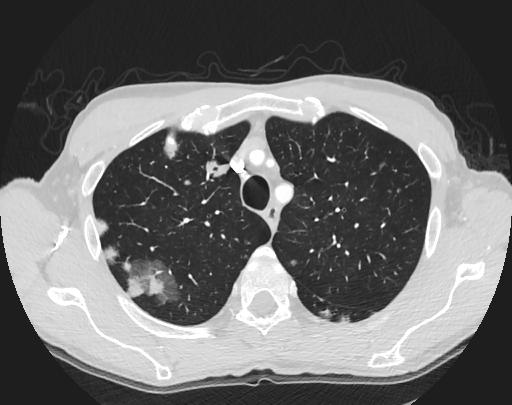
CT of the chest with intravenous contrast, axial slice, lung window (level -450, width 1500 HU).
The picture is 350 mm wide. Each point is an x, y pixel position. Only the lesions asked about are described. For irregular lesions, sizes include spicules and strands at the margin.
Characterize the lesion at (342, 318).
Nodule in the left upper lung, posteriorly, about 9 mm.
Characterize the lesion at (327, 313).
Nodule in the left upper zone, posterior, about 10 x 7 mm.
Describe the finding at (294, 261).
Nodule in the left upper lung, about 5 mm.